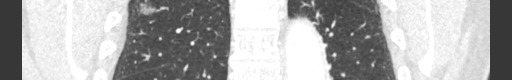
Chest CT, contrast-enhanced, coronal reformat, lung window settings.
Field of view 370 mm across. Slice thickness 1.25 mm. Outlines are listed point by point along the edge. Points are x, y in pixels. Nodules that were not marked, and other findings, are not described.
On this image: This plane shows a subsolid nodule of about 12 x 9 mm in the right lung. Most of it is hazy, with vessels visible through it. Its outline runs through 141,4 141,13 143,14 154,13 155,10 154,7 148,6 146,4.